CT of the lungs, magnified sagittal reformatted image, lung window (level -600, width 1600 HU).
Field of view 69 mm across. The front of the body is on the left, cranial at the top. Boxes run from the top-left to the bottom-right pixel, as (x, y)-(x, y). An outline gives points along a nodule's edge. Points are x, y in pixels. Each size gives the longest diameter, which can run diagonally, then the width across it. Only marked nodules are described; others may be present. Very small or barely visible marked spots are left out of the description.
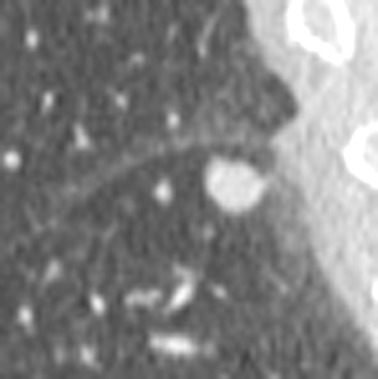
{"findings": "This plane shows at least two nodules. (1) 4 mm nodule, within (159, 181)-(174, 202). (2) Solid nodule, 12 x 10 mm, outline (207, 170) (210, 193) (226, 212) (241, 213) (262, 201) (266, 182) (262, 171) (234, 159) (217, 160).", "impression": "Multiple pulmonary nodules, up to 12 mm here."}